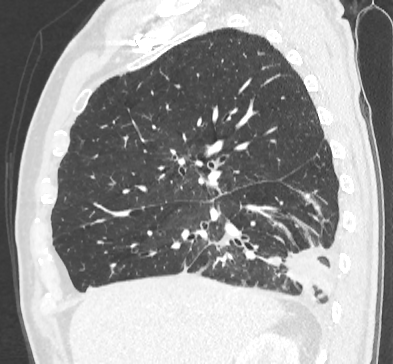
CT of the chest, sagittal reformat, lung window.
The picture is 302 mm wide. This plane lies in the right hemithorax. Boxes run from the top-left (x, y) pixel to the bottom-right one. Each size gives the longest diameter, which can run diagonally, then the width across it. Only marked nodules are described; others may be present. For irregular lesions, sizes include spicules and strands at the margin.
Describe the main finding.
A lobulated or irregular solid mass is seen in the right basal lung, posterior; it measures about 43 by 36 mm on this plane.
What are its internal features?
It is of uniform soft-tissue density and hides the vessels within it.
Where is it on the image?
Its bounding box is (285, 245) to (338, 285).